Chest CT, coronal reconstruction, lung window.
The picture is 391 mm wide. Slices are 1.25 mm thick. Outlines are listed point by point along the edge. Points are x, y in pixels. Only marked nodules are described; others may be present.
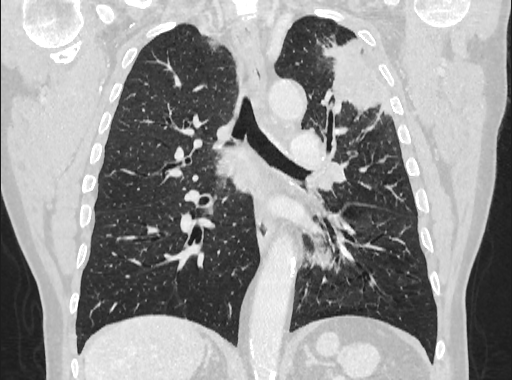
- Findings: An irregularly shaped solid mass is seen in the left upper lobe; it measures about 79 x 46 mm on this plane.
- Appearance: It is dense throughout, with no ground-glass part.
- Position: Its edge follows 319,43 325,48 322,54 331,57 336,99 366,112 378,107 377,115 391,117 390,93 375,59 362,51 366,45 357,38 344,46.
- Impression: Left upper lobe: solid mass, 79 mm.